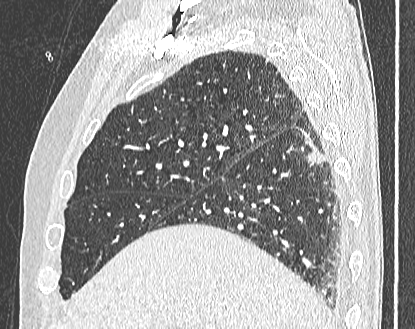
CT of the chest, contrast-enhanced, sagittal reconstruction, lung window settings.
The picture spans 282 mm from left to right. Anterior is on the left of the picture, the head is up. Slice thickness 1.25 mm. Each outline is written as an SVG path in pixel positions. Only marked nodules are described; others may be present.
There is a solid nodule in the lung, posterior, measuring about 14 x 11 mm. It is of uniform soft-tissue density and hides the vessels within it. Outline: M311 143V153L308 156V161H321L322 153L318 150L314 143Z.